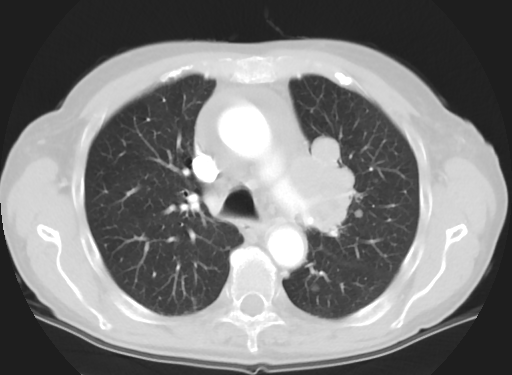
Chest CT, contrast-enhanced, axial image through the upper lungs, lung window (level -450, width 1500 HU).
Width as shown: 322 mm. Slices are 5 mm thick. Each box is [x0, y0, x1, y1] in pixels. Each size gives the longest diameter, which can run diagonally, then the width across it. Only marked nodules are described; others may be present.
Description: There are three pulmonary lesions on this slice. (1) 0.5 x 0.5 cm nodule in the upper zone of the left lung, posteriorly, within [311, 285, 318, 291]. (2) 5.9 x 3.6 cm solid mass in the left upper lobe, abutting the mediastinal or hilar structures, within [294, 138, 353, 231]. (3) Nodule, 0.7 x 0.6 cm, in the left upper lung, surrounded by aerated lung, within [355, 208, 363, 218].
Conclusion: Multiple pulmonary lesions in the left lung, up to 5.9 cm here.